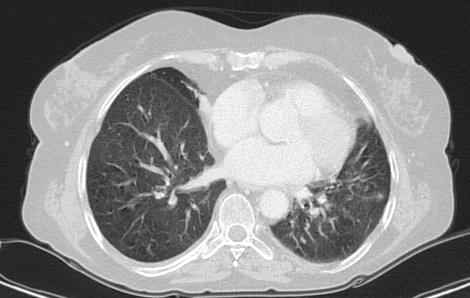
CT of the lungs, axial slice, lung window settings.
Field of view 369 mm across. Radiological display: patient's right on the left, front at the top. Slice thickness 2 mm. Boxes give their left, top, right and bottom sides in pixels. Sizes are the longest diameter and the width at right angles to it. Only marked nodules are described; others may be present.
Solid mass in the right lung, about 22 by 9 mm. It is larger on the slices above. Location on the image: left=200, top=95, right=210, bottom=121.